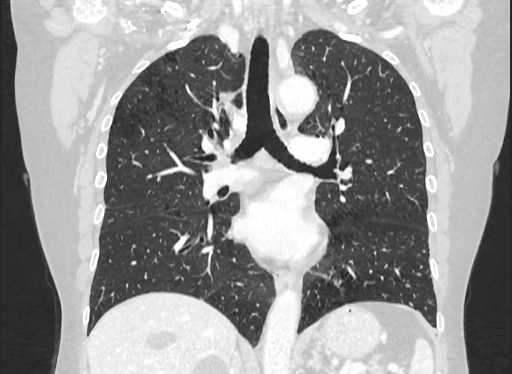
CT of the lungs with intravenous contrast, coronal reformat, lung window (level -500, width 1500 HU).
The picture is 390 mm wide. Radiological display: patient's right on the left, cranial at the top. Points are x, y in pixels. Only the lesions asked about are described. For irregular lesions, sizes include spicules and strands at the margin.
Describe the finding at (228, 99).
Irregular solid lung nodule in the right upper lobe, about 21 by 12 mm.